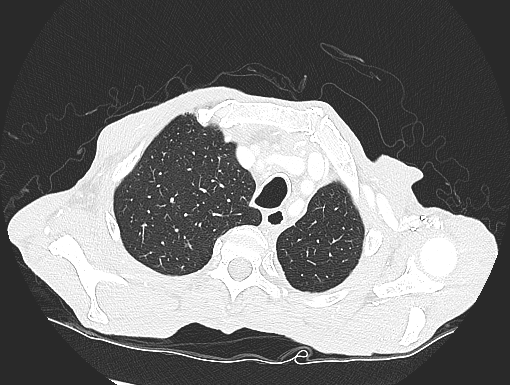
CT of the lungs, series of five axial images, cranial to caudal, lung window settings.
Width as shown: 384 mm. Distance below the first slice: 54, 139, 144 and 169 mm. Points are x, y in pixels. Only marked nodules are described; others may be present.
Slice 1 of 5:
No nodule is marked on this slice.
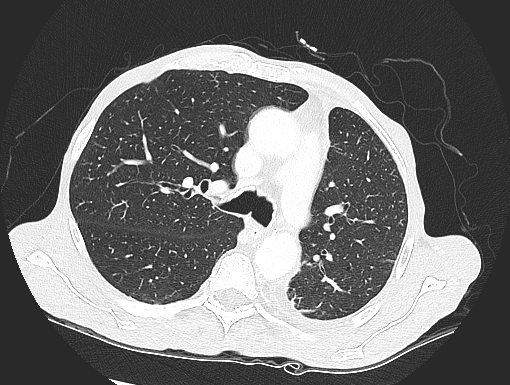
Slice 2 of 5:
No nodule is marked on this slice.
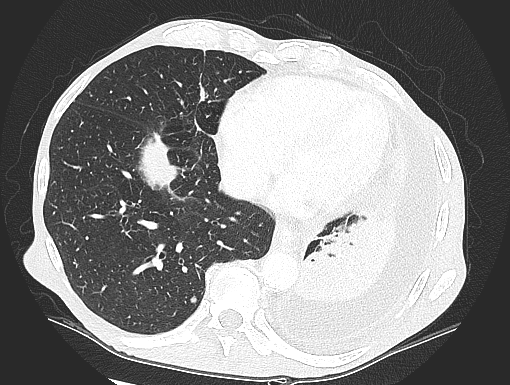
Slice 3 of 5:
This slice shows a solid pulmonary nodule of about 0.4 x 0.3 cm in the right lower lobe, posterior. It is larger on the slices below. It lies at (192, 300).
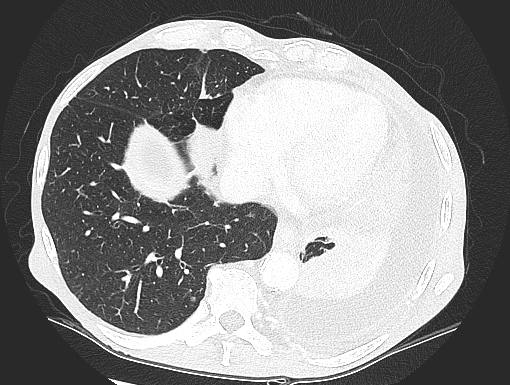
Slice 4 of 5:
There is a solid pulmonary nodule in the right lower lobe, posterior, measuring about 0.4 x 0.3 cm. It is larger on the slices above. It lies at (193, 299).
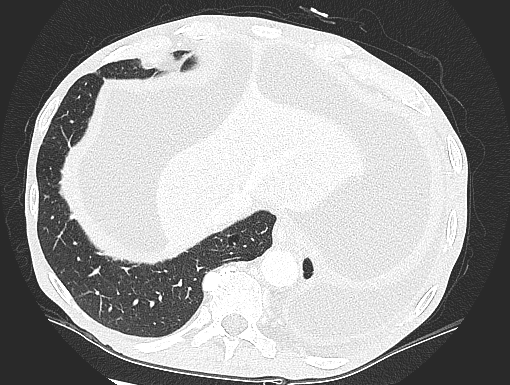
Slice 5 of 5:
No nodule is marked on this slice.
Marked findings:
Pulmonary nodule in the right lower lobe, up to 0.4 cm on these images.